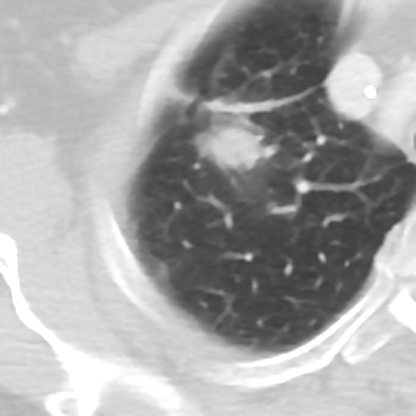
CT of the chest, targeted axial image, lung window.
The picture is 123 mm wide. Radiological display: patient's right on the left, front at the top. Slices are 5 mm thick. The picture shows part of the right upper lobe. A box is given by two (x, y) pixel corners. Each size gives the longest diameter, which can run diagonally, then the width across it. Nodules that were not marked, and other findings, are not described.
{"findings": "Solid lung nodule in the right upper lobe, about 15 x 12 mm.", "position": "Its bounding box is (212, 128)-(260, 165)."}